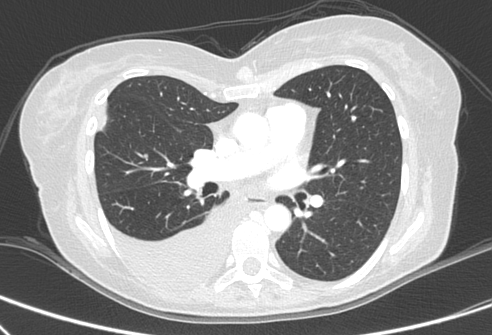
CT of the lungs with intravenous contrast, series of six axial images, cranial to caudal, lung window.
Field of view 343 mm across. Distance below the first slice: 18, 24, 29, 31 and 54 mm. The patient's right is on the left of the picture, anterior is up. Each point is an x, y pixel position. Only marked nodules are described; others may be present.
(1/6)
There is a nodule in the right lung, surrounded by aerated lung, measuring about 0.3 x 0.3 cm. It lies at (146, 155).
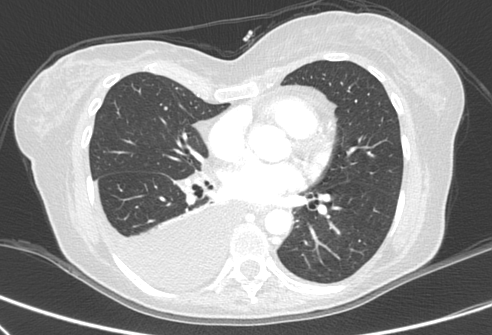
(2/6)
Nodule in the right lung, anterior, surrounded by aerated lung, about 0.3 x 0.3 cm. It lies at (166, 108).
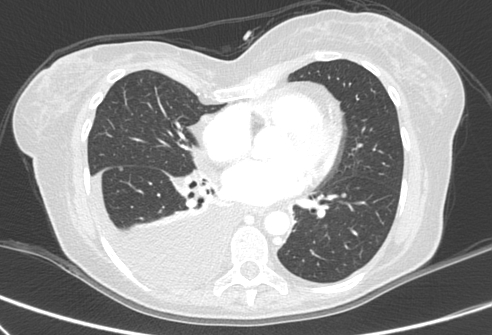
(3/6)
This slice shows two pulmonary nodules. (1) 0.4 x 0.3 cm nodule in the right lung, at (119, 168). (2) Nodule, 0.4 x 0.4 cm, in the lower zone of the left lung, at (344, 195).
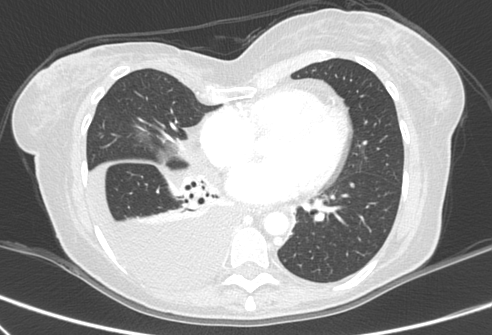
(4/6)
A nodule is seen in the left lower zone, away from the chest wall; it measures about 0.4 x 0.4 cm on this slice. Position: (352, 185).
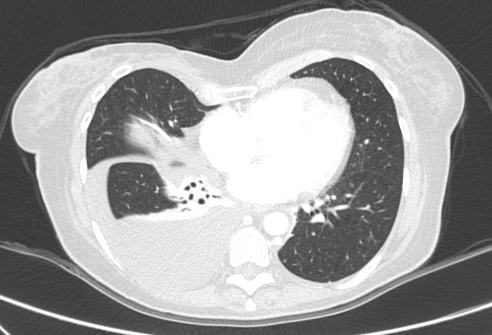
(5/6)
Two nodules are seen on this slice. (1) 0.3 x 0.3 cm nodule in the left lower zone, posteriorly, at (284, 261). (2) Nodule, 0.4 x 0.3 cm, in the lower zone of the left lung, posterior, away from the chest wall, at (313, 234).
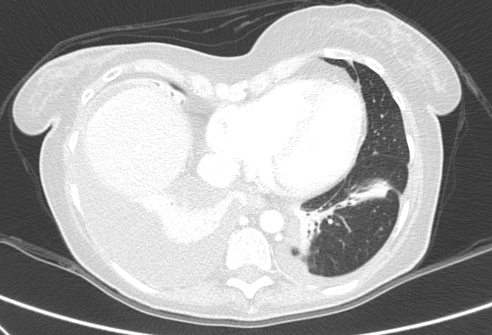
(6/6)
There is a nodule in the basal zone of the left lung, posteriorly, measuring about 0.3 x 0.2 cm. It lies at (381, 229).
IMPRESSION: These slices show multiple nodules in both lungs.